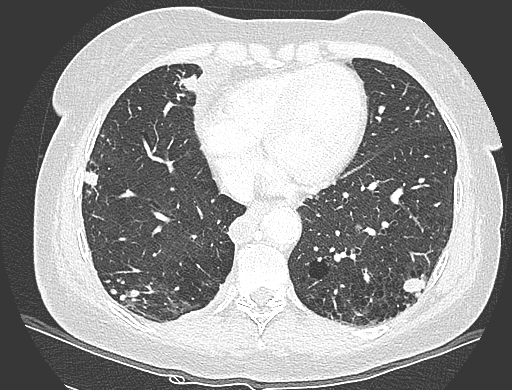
Thoracic CT with intravenous contrast, whole-chest slice followed by magnified views.
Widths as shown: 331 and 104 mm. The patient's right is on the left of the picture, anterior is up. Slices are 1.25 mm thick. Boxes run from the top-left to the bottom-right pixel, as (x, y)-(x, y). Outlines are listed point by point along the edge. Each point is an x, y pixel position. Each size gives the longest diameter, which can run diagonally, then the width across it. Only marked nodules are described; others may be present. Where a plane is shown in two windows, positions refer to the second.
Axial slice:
Five nodules are seen on this slice. (1) Nodule, 1.1 x 1.0 cm, in the right lower lung, abutting the pleura, outline (86, 171) (84, 175) (85, 182) (95, 185) (98, 179) (98, 174) (96, 174) (92, 170). (2) 0.4 x 0.3 cm nodule in the right lower lung, posterior, peripheral, at (108, 281). (3) 0.6 x 0.4 cm solid nodule in the right lower lobe, posterior, within (130, 290)-(139, 296). (4) Nodule, 1.3 x 1.1 cm, in the right lower zone, anterior, outline (193, 73) (191, 76) (186, 79) (182, 79) (181, 81) (188, 90) (193, 90) (196, 92) (197, 78) (195, 73). (5) 1.5 x 1.3 cm solid nodule in the left lower lobe, posteriorly, abutting the pleura, outline (423, 278) (420, 280) (418, 278) (408, 280) (404, 285) (404, 290) (411, 293) (415, 292) (415, 298) (417, 298) (421, 294) (420, 290) (424, 290) (425, 288) (425, 280).
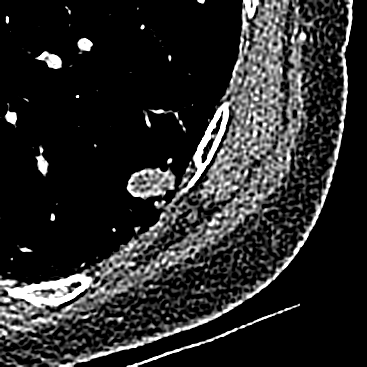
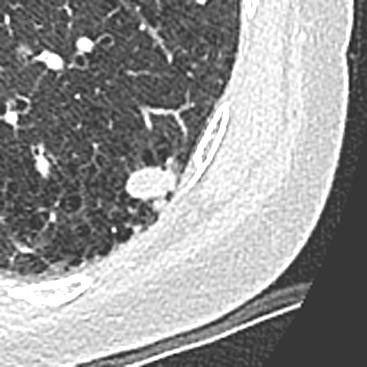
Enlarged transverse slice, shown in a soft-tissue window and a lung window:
Solid nodule in the lung, in contact with the chest wall pleura, about 1.5 x 1.3 cm. It is of uniform soft-tissue density and hides the vessels within it. It is of soft-tissue attenuation, about 70 HU. Outline: (172, 167) (163, 171) (159, 166) (152, 166) (136, 172) (128, 183) (128, 195) (145, 202) (153, 200) (153, 213) (158, 213) (168, 202) (166, 194) (174, 194) (177, 189) (177, 172).
Impression: Multiple pulmonary nodules in both lungs.